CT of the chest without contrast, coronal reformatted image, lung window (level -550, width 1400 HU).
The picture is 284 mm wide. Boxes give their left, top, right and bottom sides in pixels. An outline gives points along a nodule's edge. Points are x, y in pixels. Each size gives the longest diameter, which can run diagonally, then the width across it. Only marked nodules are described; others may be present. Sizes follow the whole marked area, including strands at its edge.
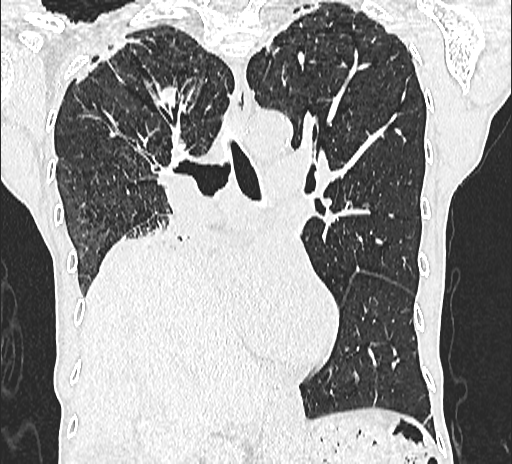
On this image: This plane shows at least two lesions. (1) 42 by 9 mm elongated opacity in the right lung, outline (138, 36) (108, 45) (99, 54) (98, 61) (85, 63) (77, 74) (77, 80) (83, 80) (99, 62) (108, 60) (126, 44) (140, 42). (2) 8 by 6 mm solid pulmonary nodule in the right lung, within left=163, top=88, right=175, bottom=96.
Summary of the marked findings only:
Multiple pulmonary lesions in the right lung, up to 42 mm here.